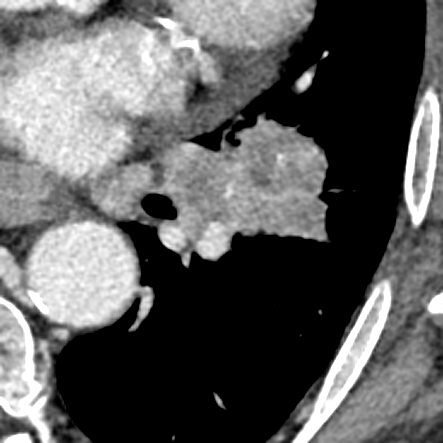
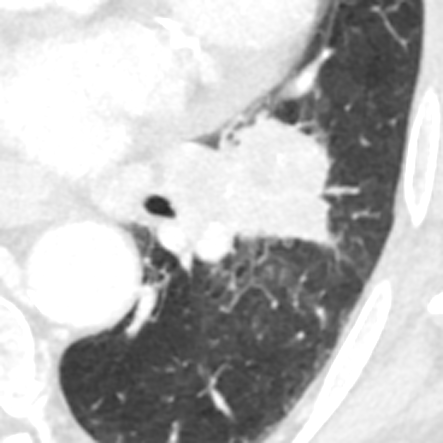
CT of the lungs, axial slice, magnified, mediastinal window, then lung window.
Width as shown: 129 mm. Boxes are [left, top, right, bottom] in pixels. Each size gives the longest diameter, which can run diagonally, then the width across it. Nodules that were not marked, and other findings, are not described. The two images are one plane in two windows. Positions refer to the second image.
- Findings: This slice shows a solid mass of about 53 by 45 mm in the lung, abutting the mediastinal or hilar structures.
- Appearance: On the soft-tissue window it remains visible, about 80 HU.
- Position: [161, 116, 329, 242].
- Impression: Solid mass in the lung, 53 mm.